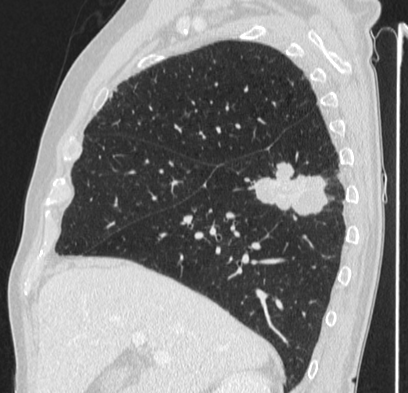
CT of the lungs with intravenous contrast, sagittal reformatted image, lung window.
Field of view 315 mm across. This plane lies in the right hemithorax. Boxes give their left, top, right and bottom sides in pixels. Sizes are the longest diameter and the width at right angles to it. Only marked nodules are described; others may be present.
FINDINGS: Solid mass in the right mid lung, posterior, about 61 by 39 mm. Its bounding box is left=252, top=161, right=329, bottom=214.
Summary: Solid mass in the right mid zone, 61 mm.